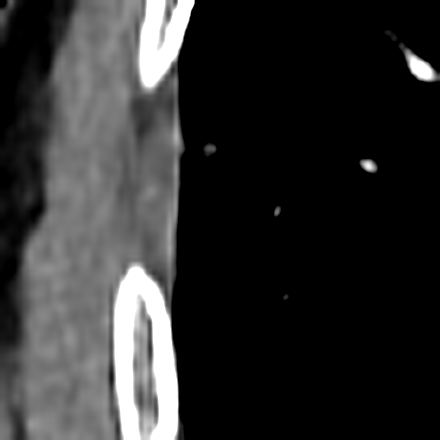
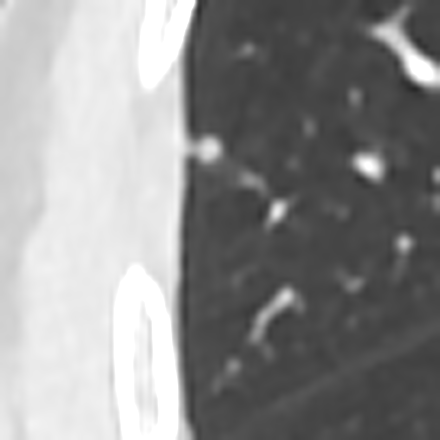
CT of the chest, one nodule in several planes.
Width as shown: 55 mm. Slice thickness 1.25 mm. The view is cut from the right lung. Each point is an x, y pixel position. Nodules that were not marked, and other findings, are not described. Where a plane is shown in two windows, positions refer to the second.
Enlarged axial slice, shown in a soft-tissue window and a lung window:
Nodule in the right lung, about 4 mm. It lies at (212, 150).
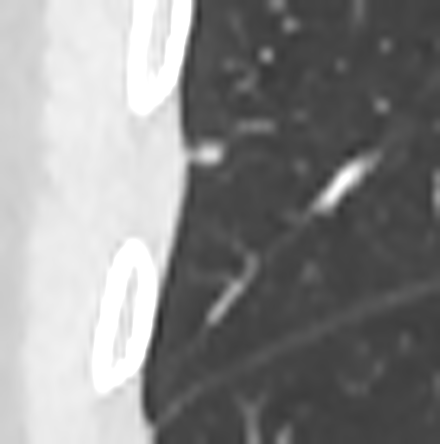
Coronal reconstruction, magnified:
A nodule is seen in the right lung; it measures about 3 mm on this plane. It lies at (216, 151).
Impression: Nodule in the right lung. It has a volume of about 22 mm³ and a craniocaudal extent of 2 mm.